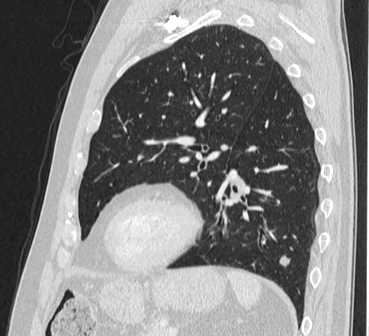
Thoracic CT with intravenous contrast, sagittal reconstruction, lung window.
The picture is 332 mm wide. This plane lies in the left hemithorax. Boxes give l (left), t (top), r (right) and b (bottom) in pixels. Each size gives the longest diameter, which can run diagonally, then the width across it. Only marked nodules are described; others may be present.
Findings: A solid lung nodule is seen in the left lower lobe, posteriorly; it measures about 1.0 x 0.9 cm on this plane. Location on the image: l=280, t=256, r=289, b=265.